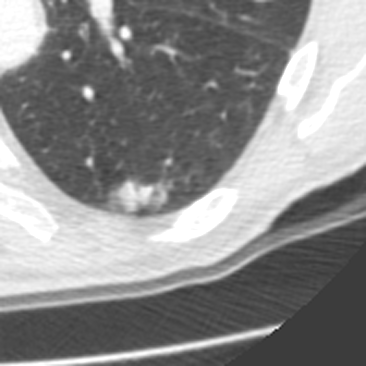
CT of the chest, series of seven magnified axial images, cranial to caudal, lung window.
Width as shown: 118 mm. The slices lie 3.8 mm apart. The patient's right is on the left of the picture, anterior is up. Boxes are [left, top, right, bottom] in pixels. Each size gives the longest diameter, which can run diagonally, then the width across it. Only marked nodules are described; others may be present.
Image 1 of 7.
A solid mass is seen in the lung; it measures about 1.7 x 1.2 cm on this slice. It is larger on the slices below. Position: [115, 177, 167, 212].
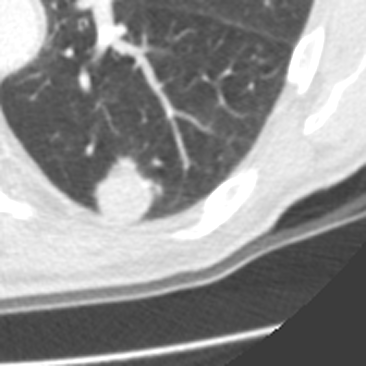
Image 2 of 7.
There is a solid mass in the lung, measuring about 2.2 x 1.9 cm. Its bounding box is [96, 157, 154, 223].
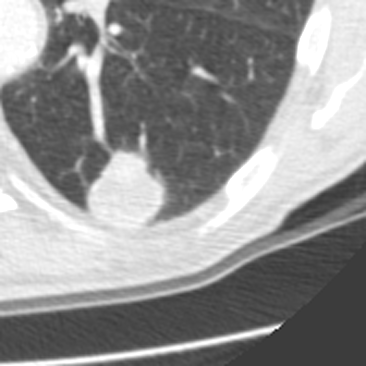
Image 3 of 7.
There is a rounded solid mass in the lung, in contact with the chest wall pleura, measuring about 2.7 x 2.4 cm. It is dense throughout, with no ground-glass part. Its bounding box is [87, 153, 162, 232].
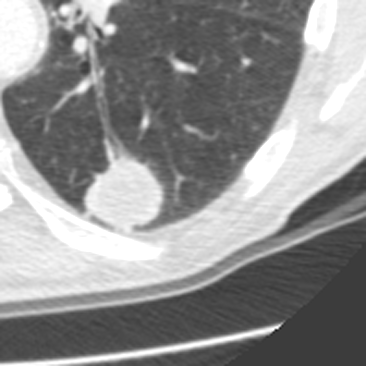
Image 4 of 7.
There is a rounded solid mass in the lung, against the costal pleura, measuring about 2.7 x 2.5 cm. It lies within [85, 157, 165, 234].
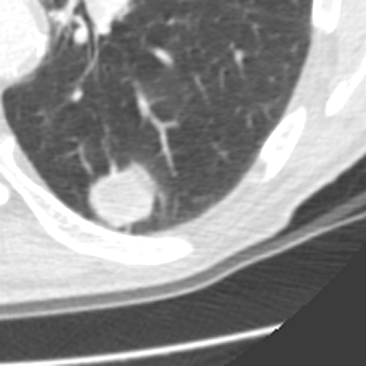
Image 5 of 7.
This slice shows a solid mass of about 2.3 x 1.8 cm in the lung. Location on the image: [92, 166, 158, 228].
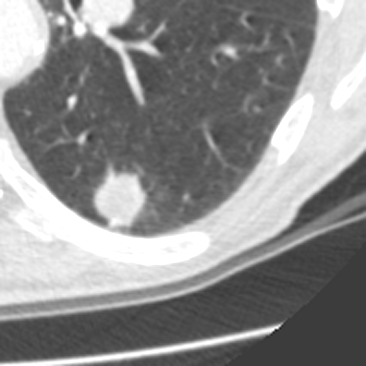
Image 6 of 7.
Solid mass in the lung, about 2.2 x 1.8 cm. Position: [94, 162, 147, 228].
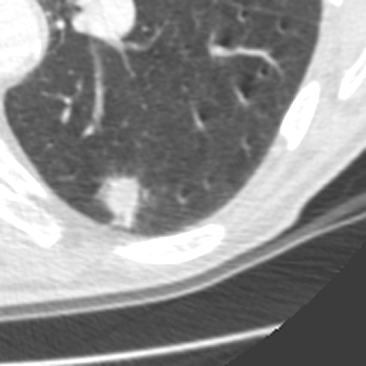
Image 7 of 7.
A solid mass is seen in the lung; it measures about 1.8 x 1.5 cm on this slice. It is larger on the slices above. It lies within [98, 176, 141, 228].
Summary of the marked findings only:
Solid mass in the lung, up to 2.7 cm on these images.